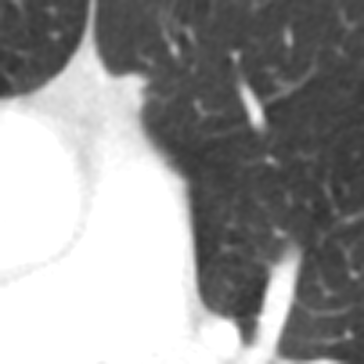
CT of the lungs, enlarged transverse slice, lung window settings.
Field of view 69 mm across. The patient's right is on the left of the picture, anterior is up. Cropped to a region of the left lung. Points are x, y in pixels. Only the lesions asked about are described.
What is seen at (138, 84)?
Oval solid nodule in the left lung, abutting the mediastinal or hilar structures, about 8 by 5 mm.